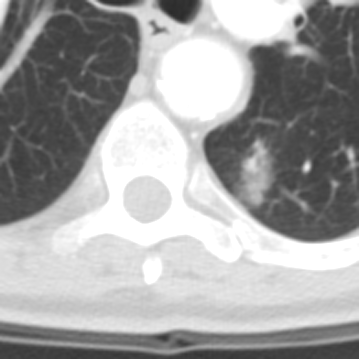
Thoracic CT, magnified axial image, lung window settings.
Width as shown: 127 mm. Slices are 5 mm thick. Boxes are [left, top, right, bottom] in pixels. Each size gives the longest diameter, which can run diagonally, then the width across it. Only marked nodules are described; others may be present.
FINDINGS: Solid nodule in the lung, about 23 by 13 mm. Position: [242, 143, 277, 207].